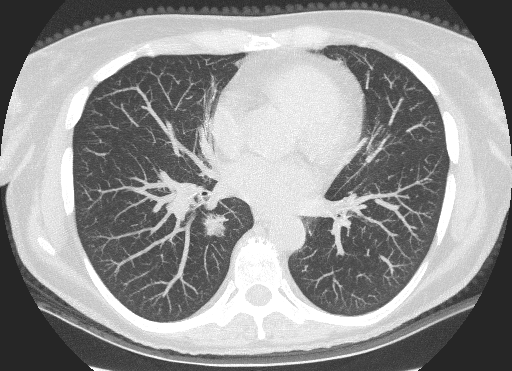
Chest CT, axial maximum intensity projection, 11 mm slab, lung window (level -500, width 1500 HU).
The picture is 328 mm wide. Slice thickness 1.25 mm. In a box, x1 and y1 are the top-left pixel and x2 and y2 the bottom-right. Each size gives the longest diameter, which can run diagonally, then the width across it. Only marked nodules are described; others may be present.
- Findings: This projection shows a nodule of about 1.8 x 1.5 cm in the right lung.
- Position: x1=203 y1=214 x2=225 y2=236.
- Impression: 1.8 cm nodule in the right lung.